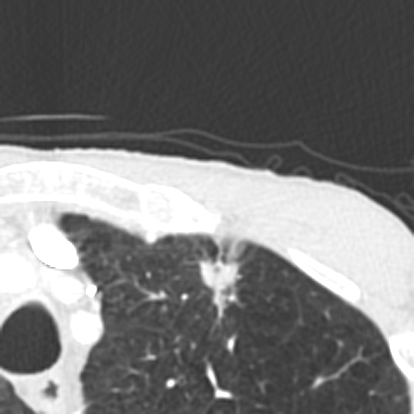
CT of the chest, enlarged transverse slice, lung window settings.
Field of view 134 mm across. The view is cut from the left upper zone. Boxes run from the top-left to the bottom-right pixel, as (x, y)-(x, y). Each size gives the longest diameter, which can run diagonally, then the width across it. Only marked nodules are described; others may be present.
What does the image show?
A solid nodule is seen in the left upper lung; it measures about 19 x 13 mm on this slice.
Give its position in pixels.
It lies within (200, 259)-(239, 316).